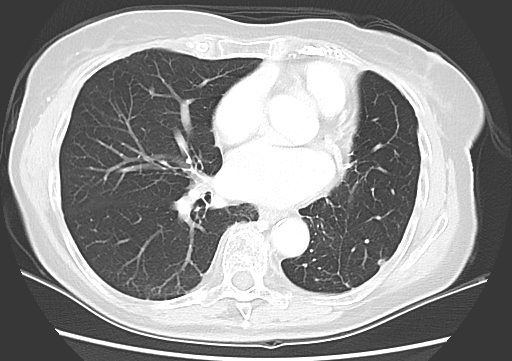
CT of the chest, series of four axial images, cranial to caudal, lung window (level -600, width 1500 HU).
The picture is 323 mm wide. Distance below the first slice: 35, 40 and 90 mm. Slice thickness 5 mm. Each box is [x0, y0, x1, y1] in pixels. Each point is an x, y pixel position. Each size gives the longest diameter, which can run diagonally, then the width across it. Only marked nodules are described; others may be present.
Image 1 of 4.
Solid lung nodule in the left lung, posterior, abutting the pleura, about 0.6 x 0.4 cm. It lies within [377, 259, 385, 266].
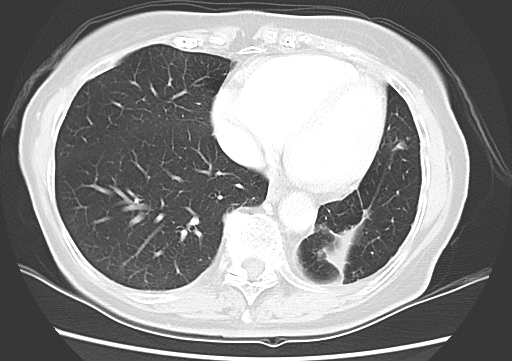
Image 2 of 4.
This slice shows a lung nodule of about 0.8 x 0.6 cm in the basal zone of the left lung, anteriorly. Position: [395, 141, 406, 150].
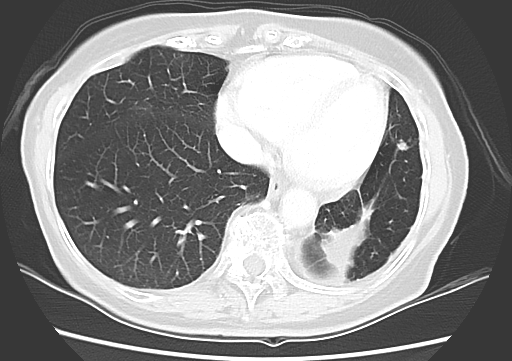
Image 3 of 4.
There is a lung nodule in the basal zone of the left lung, anterior, peripheral, measuring about 0.9 x 0.8 cm. It lies about 6 mm from the chest wall pleura. Location on the image: [396, 138, 409, 150].
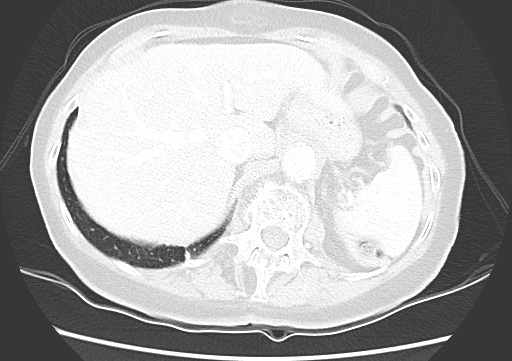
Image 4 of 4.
This slice shows a lung nodule of about 0.5 x 0.5 cm in the basal zone of the right lung, posteriorly, abutting the pleura. Location on the image: (187, 253).
Impression: Multiple pulmonary nodules in both lungs.